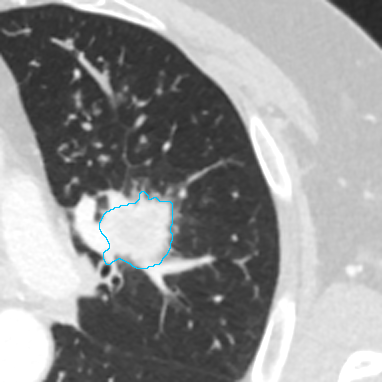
Thoracic CT, magnified axial image, lung window (level -500, width 1500 HU).
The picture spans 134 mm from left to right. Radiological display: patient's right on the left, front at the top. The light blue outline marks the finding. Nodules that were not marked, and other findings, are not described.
Solid mass in the lung, about 30 by 25 mm. It is dense throughout, with no ground-glass part.